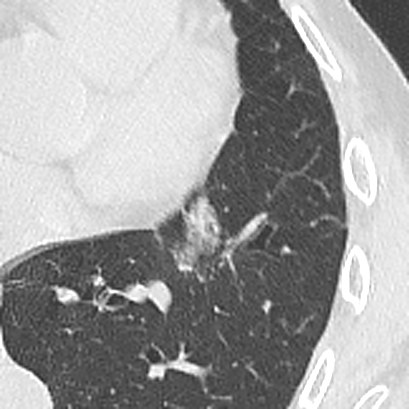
Chest CT, six magnified axial slices from top to bottom, lung window settings.
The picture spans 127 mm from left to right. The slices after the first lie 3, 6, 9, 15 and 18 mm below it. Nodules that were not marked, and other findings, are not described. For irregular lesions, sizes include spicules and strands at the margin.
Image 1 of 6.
There is a solid nodule in the lung, measuring about 24 by 14 mm.
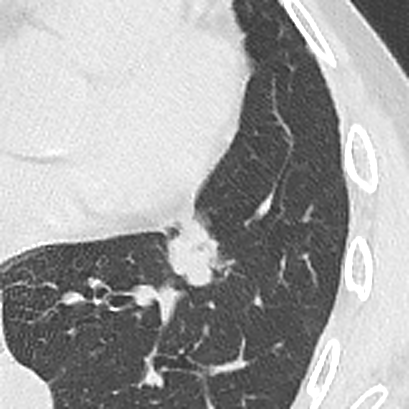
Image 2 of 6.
At this level it is about 22 by 16 mm.
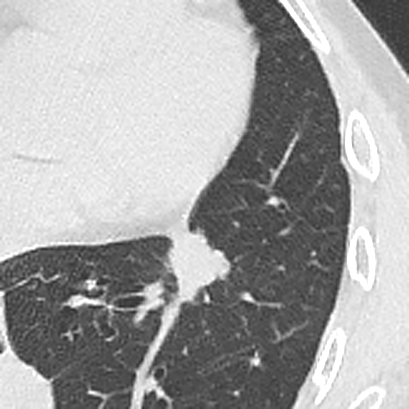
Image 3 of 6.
At this level it is about 24 by 20 mm.
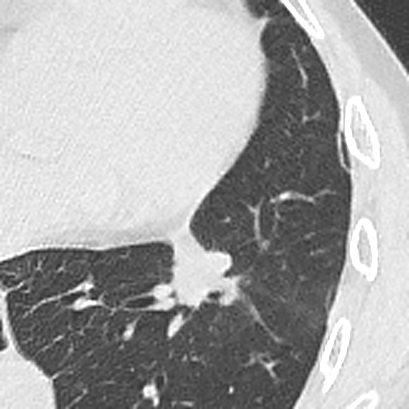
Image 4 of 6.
At this level it is about 26 by 20 mm.
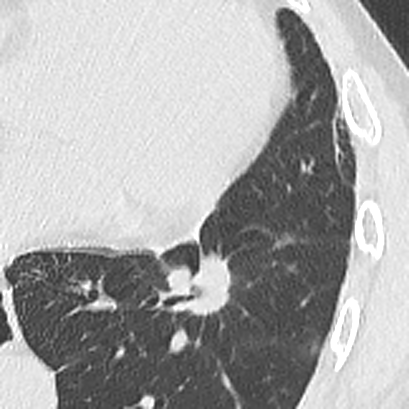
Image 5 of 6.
The nodule measures about 20 by 18 mm here.
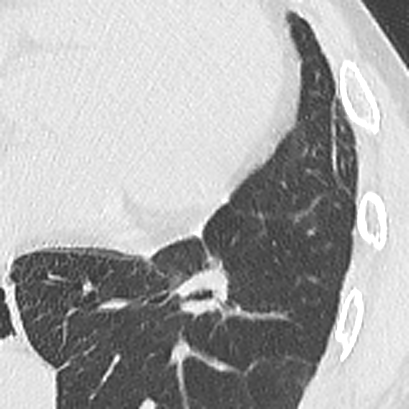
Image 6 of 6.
It measures about 14 by 10 mm on this slice.
Summary: Solid nodule in the lung, up to 26 mm on these images.